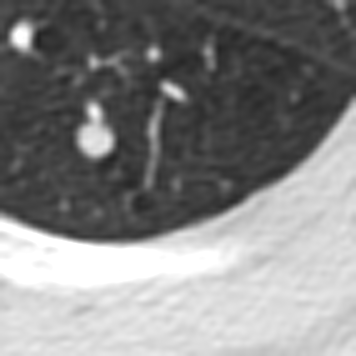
CT of the chest, series of three magnified axial images, cranial to caudal, lung window settings.
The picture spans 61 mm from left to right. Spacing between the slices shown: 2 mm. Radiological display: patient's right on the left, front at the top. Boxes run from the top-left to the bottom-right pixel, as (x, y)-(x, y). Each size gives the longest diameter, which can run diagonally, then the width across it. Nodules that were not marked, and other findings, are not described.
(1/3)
Solid nodule in the lung, about 6 mm. Its bounding box is (80, 125)-(114, 159).
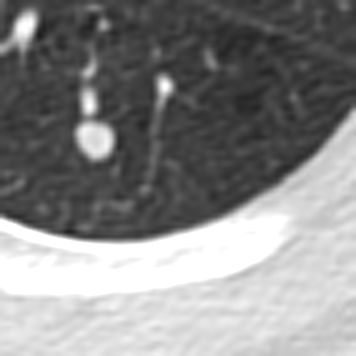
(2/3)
Solid nodule in the lung, about 7 mm. Position: (80, 125)-(114, 159).
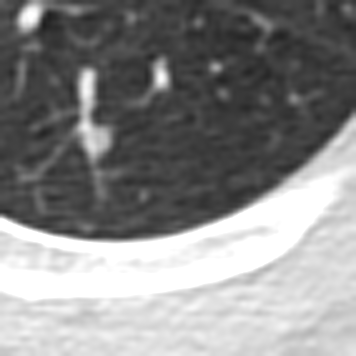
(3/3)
Solid nodule in the lung, about 6 mm. Position: (85, 130)-(114, 162).
IMPRESSION: Solid nodule in the lung, up to 7 mm on these images.